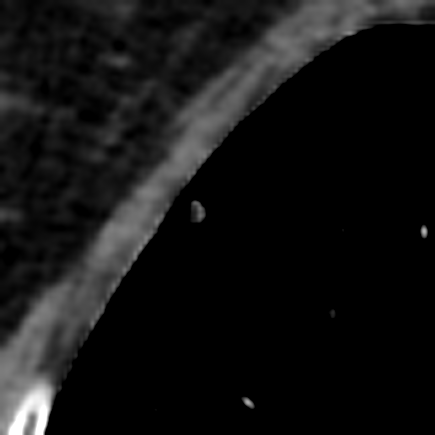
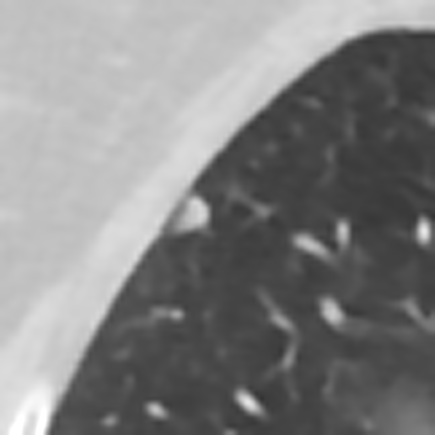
Thoracic CT, one nodule in several planes.
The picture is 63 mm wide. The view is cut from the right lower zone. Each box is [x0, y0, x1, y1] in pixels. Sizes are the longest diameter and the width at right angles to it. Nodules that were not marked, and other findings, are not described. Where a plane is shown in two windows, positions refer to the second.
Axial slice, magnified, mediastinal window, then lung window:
Nodule in the right lower zone, in contact with the chest wall pleura, about 7 x 5 mm. It lies within [169, 193, 208, 235].
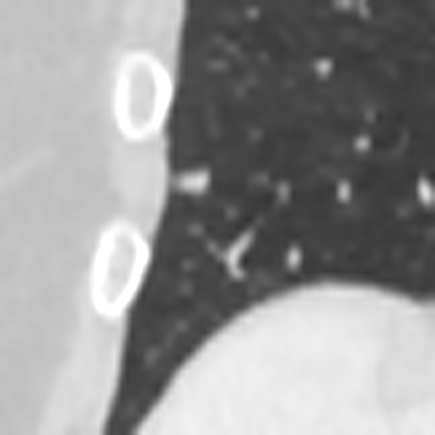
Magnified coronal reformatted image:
There is a nodule in the right lower zone, measuring about 5 mm. It lies within [179, 165, 210, 190].
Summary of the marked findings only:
Nodule in the lower zone of the right lung. It measures 7 x 5 mm on its widest slice and 4 mm from top to bottom, volume about 78 mm³.